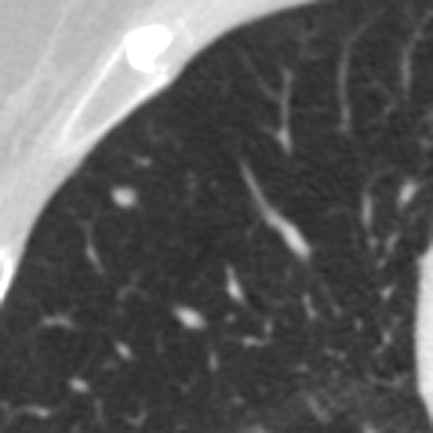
CT of the lungs, enlarged axial slice, lung window settings.
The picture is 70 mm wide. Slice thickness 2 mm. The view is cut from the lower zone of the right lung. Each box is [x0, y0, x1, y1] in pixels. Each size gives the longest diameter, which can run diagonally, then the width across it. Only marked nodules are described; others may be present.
{"findings": "There is a lung nodule in the lower zone of the right lung, close to the pleura, measuring about 0.4 x 0.4 cm.", "position": "[113, 189, 137, 206]."}